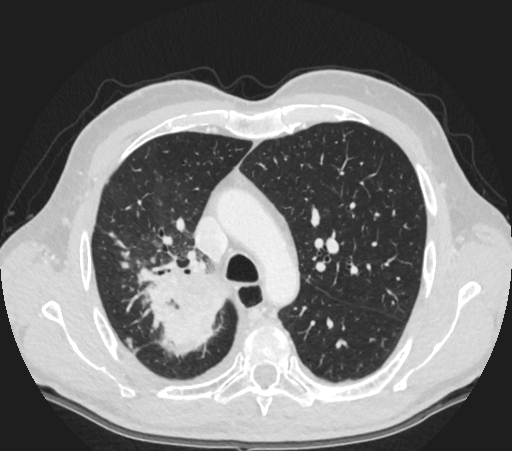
Thoracic CT, contrast-enhanced, axial image, lung window.
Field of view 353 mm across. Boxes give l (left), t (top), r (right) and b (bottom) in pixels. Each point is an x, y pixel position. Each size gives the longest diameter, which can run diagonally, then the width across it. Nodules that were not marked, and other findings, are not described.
- Findings: There are two pulmonary lesions on this slice. (1) 6 by 3 mm nodule in the right upper lung, posterior, at (129, 342). (2) Solid mass, 64 by 55 mm, in the upper zone of the right lung, against the mediastinum or hilum, within l=146, t=269, r=226, b=355.